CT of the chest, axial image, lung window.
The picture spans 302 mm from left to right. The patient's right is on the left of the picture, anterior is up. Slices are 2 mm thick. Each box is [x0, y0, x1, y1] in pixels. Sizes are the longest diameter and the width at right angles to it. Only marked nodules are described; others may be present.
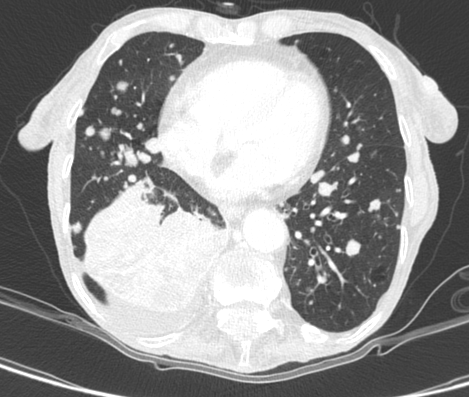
FINDINGS: There is a solid lung nodule in the basal zone of the left lung, posterior, surrounded by aerated lung, measuring about 1.1 x 0.8 cm. Its bounding box is [347, 241, 360, 255].